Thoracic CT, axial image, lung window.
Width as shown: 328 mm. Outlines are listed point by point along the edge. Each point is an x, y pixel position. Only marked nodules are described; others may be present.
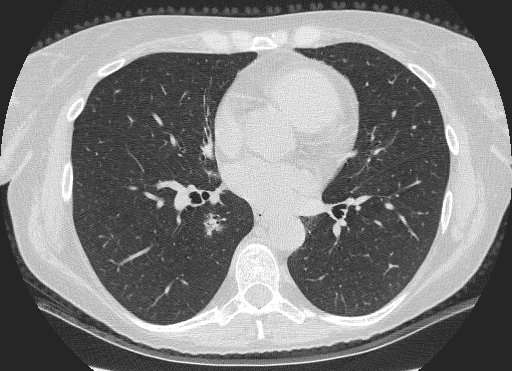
Lung nodule in the right lung, about 1.3 x 1.2 cm. Its edge follows 211,214 209,216 209,219 203,224 207,234 211,234 214,230 221,229 220,222 219,224 215,223 218,221 214,220 213,218 215,216.